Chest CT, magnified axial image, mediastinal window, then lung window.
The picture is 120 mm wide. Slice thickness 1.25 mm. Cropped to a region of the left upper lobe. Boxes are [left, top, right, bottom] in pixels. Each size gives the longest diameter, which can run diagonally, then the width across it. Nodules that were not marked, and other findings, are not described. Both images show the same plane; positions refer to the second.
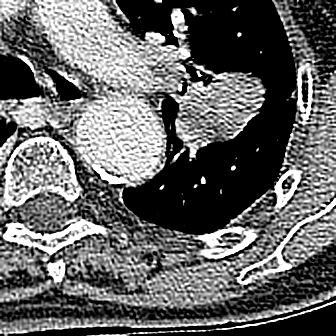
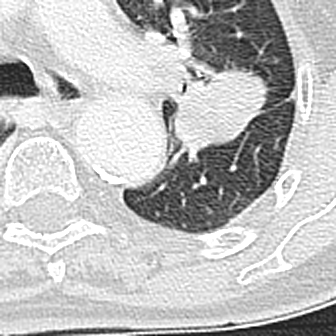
There is a solid mass in the left upper lobe, against the mediastinum or hilum, measuring about 37 x 26 mm. It is of soft-tissue attenuation, about 80 HU. Location on the image: [171, 69, 266, 154].